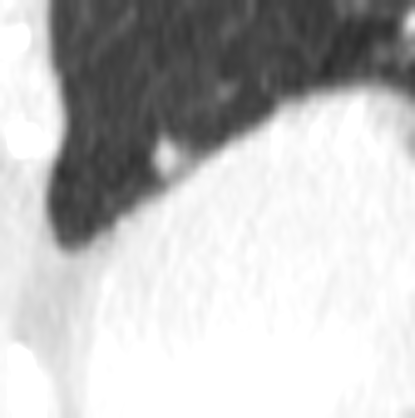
Chest CT, magnified sagittal reconstruction, lung window.
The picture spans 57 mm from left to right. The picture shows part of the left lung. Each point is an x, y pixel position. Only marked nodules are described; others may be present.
FINDINGS: This plane shows a nodule of about 6 mm in the left lung. Location on the image: (172, 154).
IMPRESSION: Left lung: nodule, mean diameter 5 mm.